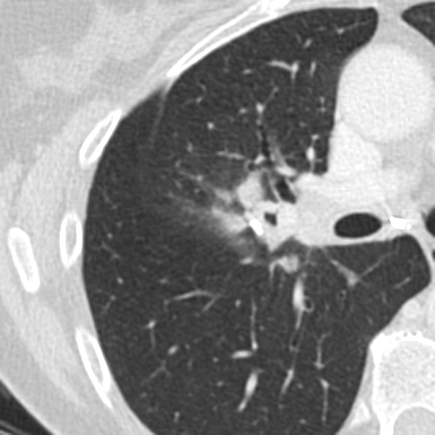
Chest CT, enlarged axial image, lung window.
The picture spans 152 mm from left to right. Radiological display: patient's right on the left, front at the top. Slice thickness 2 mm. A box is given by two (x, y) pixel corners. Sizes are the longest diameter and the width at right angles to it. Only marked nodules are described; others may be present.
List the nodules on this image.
This slice shows three pulmonary nodules. (1) Solid nodule, 1.4 x 0.7 cm, within (214, 206)-(246, 234). (2) 1.5 x 1.1 cm solid nodule, within (234, 170)-(265, 209). (3) 0.9 x 0.7 cm solid nodule, within (278, 255)-(301, 273).